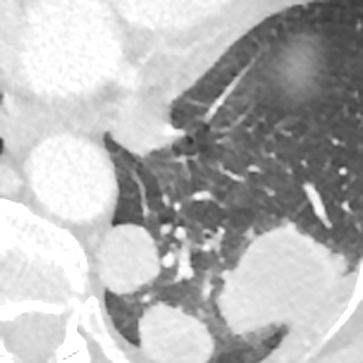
CT of the chest, targeted axial slice, lung window.
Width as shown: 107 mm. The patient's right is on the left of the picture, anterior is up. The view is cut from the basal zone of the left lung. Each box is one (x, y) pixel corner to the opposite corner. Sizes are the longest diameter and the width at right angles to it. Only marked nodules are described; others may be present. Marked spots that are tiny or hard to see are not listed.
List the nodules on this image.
This slice shows at least three lesions. (1) Solid pulmonary nodule, 23 by 20 mm, in the left basal lung, within (96, 221) to (161, 295). (2) Solid pulmonary nodule, 20 by 17 mm, in the left lung, within (117, 98) to (178, 156). (3) Solid mass, 41 by 28 mm, in the left lung, within (220, 224) to (345, 338).